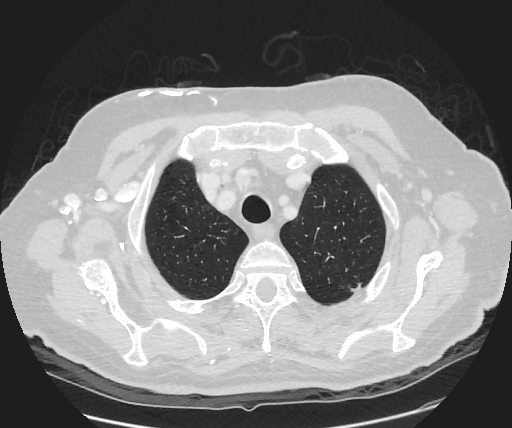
Chest CT, contrast-enhanced, series of six axial images, cranial to caudal, lung window (level -450, width 1500 HU).
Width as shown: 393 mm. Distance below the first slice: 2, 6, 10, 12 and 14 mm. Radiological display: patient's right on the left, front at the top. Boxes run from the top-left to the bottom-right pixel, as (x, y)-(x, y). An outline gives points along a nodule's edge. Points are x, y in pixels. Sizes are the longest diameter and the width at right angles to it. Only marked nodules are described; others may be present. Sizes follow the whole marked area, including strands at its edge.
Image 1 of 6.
There is a cluster of touching nodules or irregular nodule in the upper zone of the left lung, posteriorly, measuring about 11 x 5 mm. This slice passes near its upper edge. Its bounding box is (351, 283)-(362, 292).
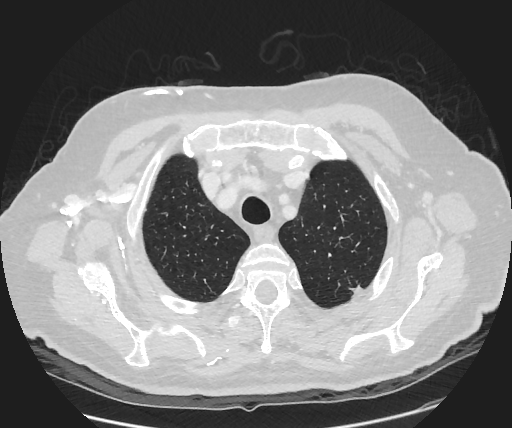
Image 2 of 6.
This slice shows a cluster of touching nodules or irregular nodule of about 12 x 8 mm in the left upper zone, posterior. It is larger on the slices below. Its outline runs through (363, 288) (358, 285) (354, 289) (349, 289) (353, 292) (353, 295) (351, 297) (352, 298) (363, 290).
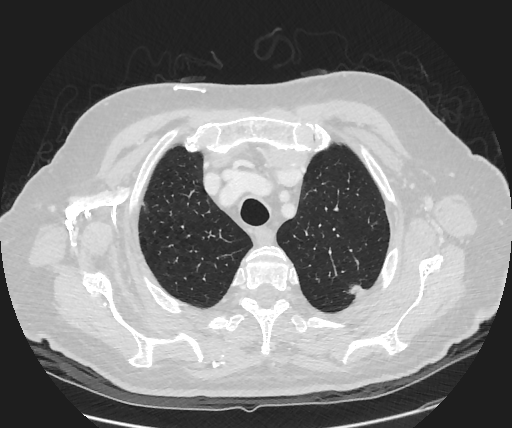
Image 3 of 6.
There is a lung nodule in the left upper zone, posteriorly, measuring about 14 x 11 mm. Position: (349, 285)-(367, 299).
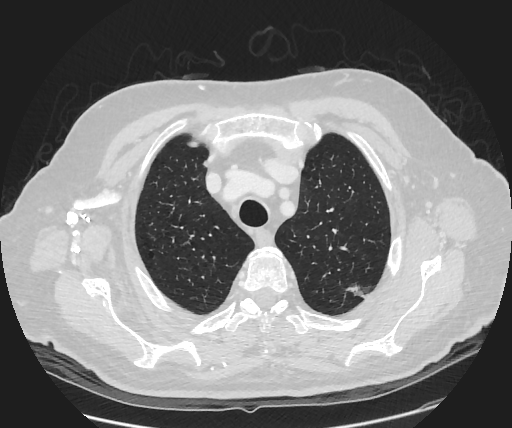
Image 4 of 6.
Lung nodule in the left upper zone, posteriorly, abutting the pleura, about 23 x 11 mm. Position: (346, 286)-(375, 298).
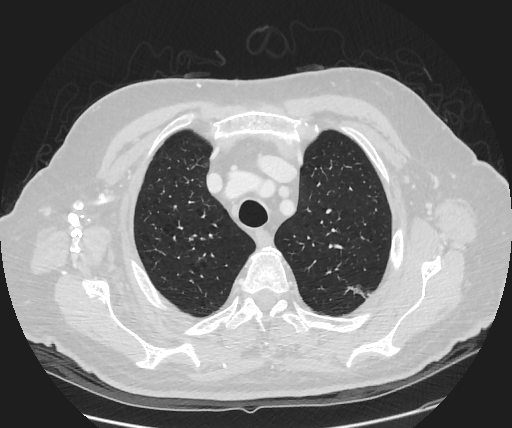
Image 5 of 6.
There is an irregular nodule or cluster of touching nodules in the left upper lung, posteriorly, measuring about 19 x 10 mm. Position: (348, 285)-(371, 299).
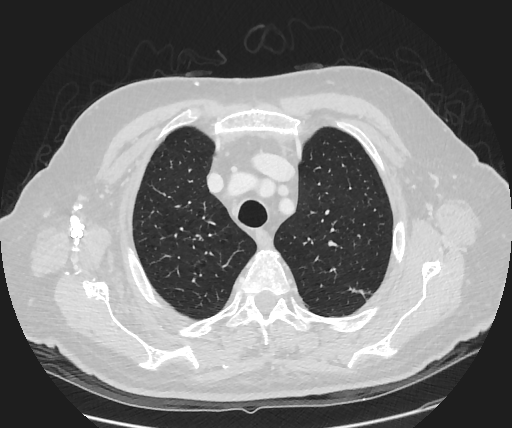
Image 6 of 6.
This slice shows an irregular nodule or cluster of touching nodules of about 18 x 8 mm in the upper zone of the left lung, posteriorly. This slice passes near its lower edge. Its edge follows (348, 290) (351, 293) (358, 293) (362, 295) (364, 298) (366, 294) (370, 294) (371, 291) (365, 292) (363, 289) (357, 290) (351, 287).
Summary: Lung nodule in the left upper zone, up to 23 mm on these images.